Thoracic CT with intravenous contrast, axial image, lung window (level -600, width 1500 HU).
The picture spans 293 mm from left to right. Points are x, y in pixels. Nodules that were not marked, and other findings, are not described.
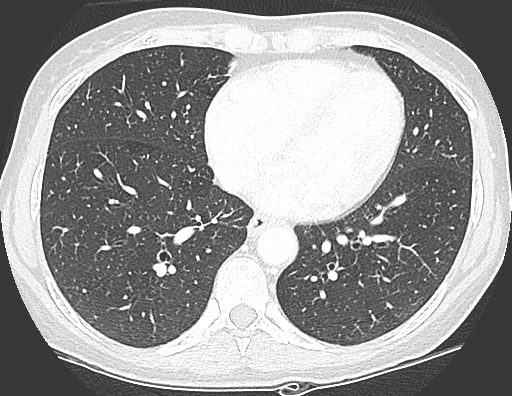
Findings: A lung nodule is seen in the right lung, anteriorly, surrounded by aerated lung; it measures about 4 mm on this slice. It lies at (164, 83).
Conclusion: Right lung: lung nodule, 3 mm in average diameter.